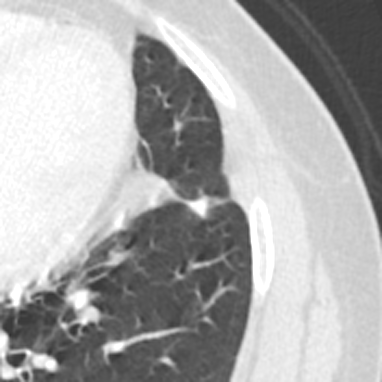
CT of the chest, targeted axial slice, lung window settings.
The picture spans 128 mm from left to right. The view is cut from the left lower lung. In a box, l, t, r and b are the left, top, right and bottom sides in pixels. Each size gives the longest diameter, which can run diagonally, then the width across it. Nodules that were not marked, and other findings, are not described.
{"findings": "This slice shows a solid lesion of about 24 x 14 mm in the lower zone of the left lung.", "position": "l=109, t=171, r=175, b=220."}